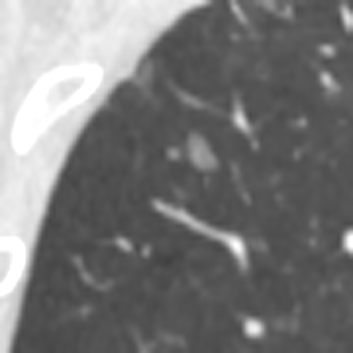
Thoracic CT, magnified coronal reconstruction, lung window (level -600, width 1500 HU).
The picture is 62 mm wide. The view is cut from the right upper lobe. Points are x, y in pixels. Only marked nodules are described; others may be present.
- Findings: Lung nodule in the right upper lobe, about 6 mm.
- Position: It lies at (204, 157).
- Impression: Lung nodule in the right upper lobe, 6 mm.